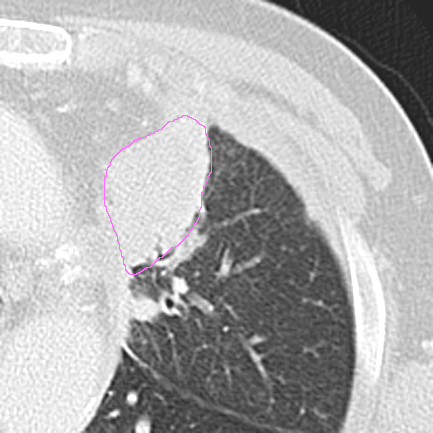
Chest CT, enlarged axial slice, lung window (level -500, width 1500 HU).
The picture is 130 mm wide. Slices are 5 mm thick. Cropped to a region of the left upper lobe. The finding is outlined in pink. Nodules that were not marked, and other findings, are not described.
Description: Solid mass in the left upper lobe, about 5.0 x 3.0 cm.